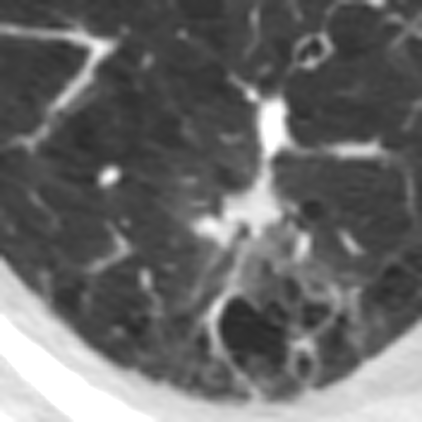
Thoracic CT, three magnified axial slices from top to bottom, lung window (level -550, width 1400 HU).
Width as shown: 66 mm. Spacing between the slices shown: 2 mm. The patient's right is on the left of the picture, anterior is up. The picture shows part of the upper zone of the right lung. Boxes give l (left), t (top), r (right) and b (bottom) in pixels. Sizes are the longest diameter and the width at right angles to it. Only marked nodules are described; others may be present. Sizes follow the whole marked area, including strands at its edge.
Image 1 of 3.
Irregular nodule or cluster of touching nodules in the upper zone of the right lung, away from the chest wall, about 16 x 9 mm. It is dense throughout, with no ground-glass part. Its bounding box is l=198, t=163, r=287, b=251.
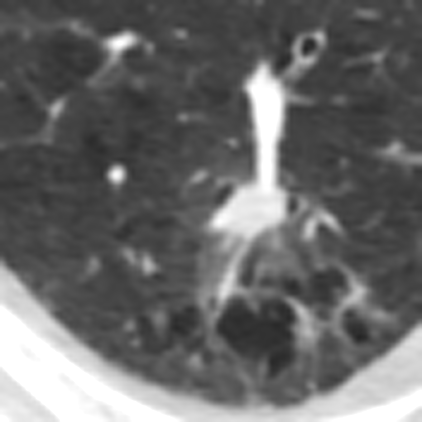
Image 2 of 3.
There are two pulmonary nodules on this slice. (1) 13 x 8 mm solid pulmonary nodule in the upper zone of the right lung, away from the chest wall, within l=211, t=187, r=292, b=242. (2) 6 mm pulmonary nodule in the right lung, peripheral, within l=293, t=312, r=325, b=349.
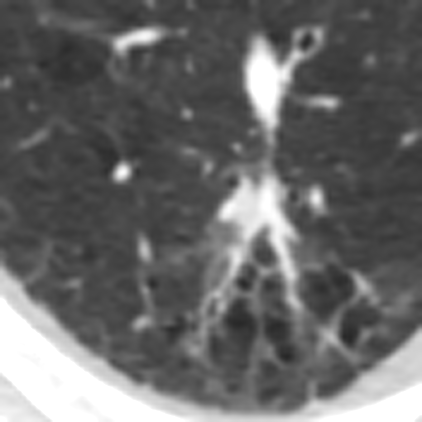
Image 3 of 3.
Solid pulmonary nodule in the upper zone of the right lung, about 12 x 10 mm. Its bounding box is l=221, t=178, r=287, b=244.
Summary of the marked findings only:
Multiple pulmonary nodules in the right lung.